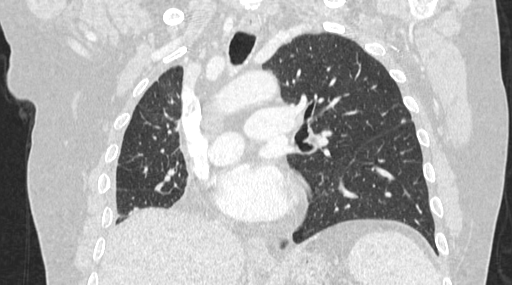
CT of the chest, coronal reconstruction, lung window.
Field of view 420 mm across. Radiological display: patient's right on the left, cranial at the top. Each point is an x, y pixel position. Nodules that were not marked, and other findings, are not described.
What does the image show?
This plane shows a nodule of about 5 mm in the left upper zone.
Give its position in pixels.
It lies at (403, 121).